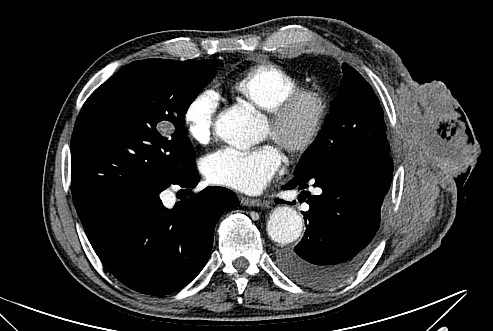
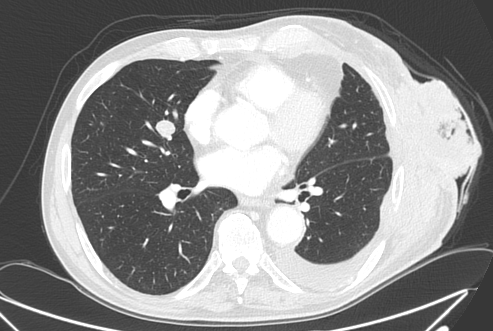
CT of the lungs, transverse slice, mediastinal window, then lung window.
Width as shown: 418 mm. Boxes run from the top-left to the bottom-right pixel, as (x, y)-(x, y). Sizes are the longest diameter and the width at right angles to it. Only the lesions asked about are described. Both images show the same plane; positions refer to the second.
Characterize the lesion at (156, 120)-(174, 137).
Solid nodule in the right mid zone, surrounded by aerated lung, about 1.7 x 1.4 cm. It is dense throughout, with no ground-glass part. On the soft-tissue window it remains visible, about 30 HU.